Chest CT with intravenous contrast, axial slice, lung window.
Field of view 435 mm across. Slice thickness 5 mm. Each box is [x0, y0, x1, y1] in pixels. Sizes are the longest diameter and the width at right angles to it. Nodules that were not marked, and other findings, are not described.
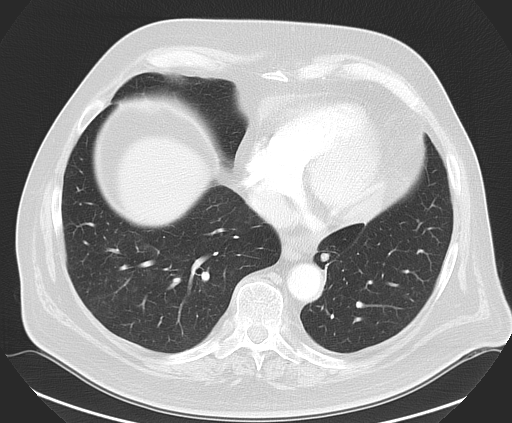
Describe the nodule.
A pulmonary nodule is seen in the lower zone of the left lung; it measures about 9 mm on this slice.
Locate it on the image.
Location on the image: [320, 253, 329, 261].